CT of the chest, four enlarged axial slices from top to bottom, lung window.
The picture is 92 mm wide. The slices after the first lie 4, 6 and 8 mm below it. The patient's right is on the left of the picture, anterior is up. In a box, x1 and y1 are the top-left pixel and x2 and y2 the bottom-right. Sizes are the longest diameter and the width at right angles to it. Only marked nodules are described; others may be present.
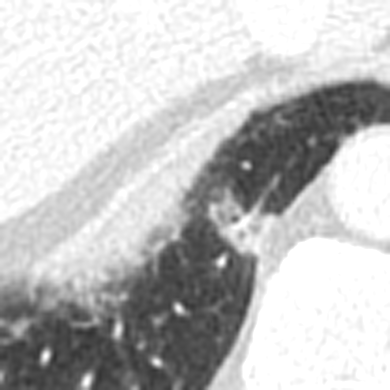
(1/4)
A solid nodule is seen in the lung; it measures about 17 by 15 mm on this slice. It is of uniform soft-tissue density and hides the vessels within it. Position: x1=210 y1=191 x2=276 y2=258.
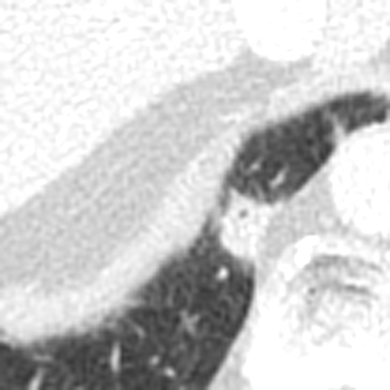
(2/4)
There is a solid nodule in the lung, measuring about 18 by 16 mm. Its bounding box is x1=218 y1=195 x2=284 y2=265.
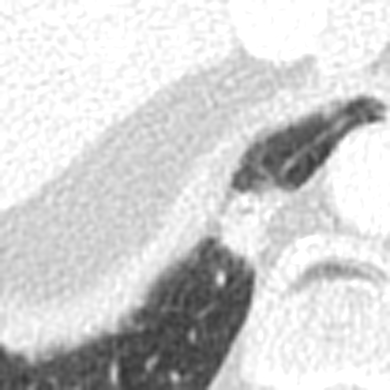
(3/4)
There is a solid nodule in the lung, measuring about 21 by 15 mm. Its bounding box is x1=221 y1=188 x2=295 y2=261.
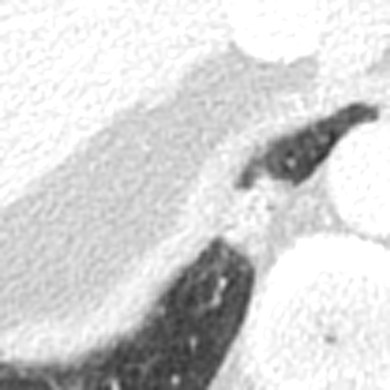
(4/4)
Solid nodule in the lung, about 19 by 16 mm. Position: x1=221 y1=180 x2=291 y2=254.
IMPRESSION: Solid nodule in the lung, up to 21 mm on these images.